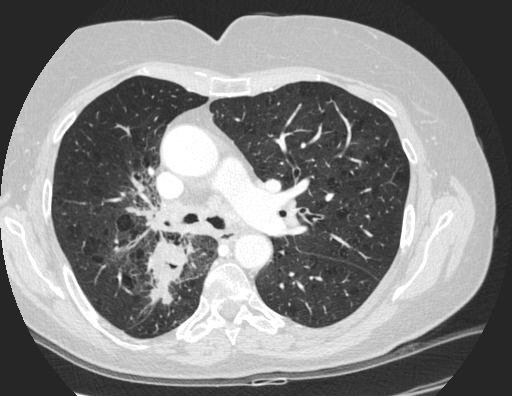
CT of the chest, transverse slice, lung window.
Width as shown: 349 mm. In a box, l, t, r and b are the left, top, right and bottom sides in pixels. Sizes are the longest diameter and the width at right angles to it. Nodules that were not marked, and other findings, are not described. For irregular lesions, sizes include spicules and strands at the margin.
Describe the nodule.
This slice shows a solid mass of about 4.6 x 2.7 cm in the right lung, posterior.
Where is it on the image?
Its bounding box is l=148, t=237, r=186, b=303.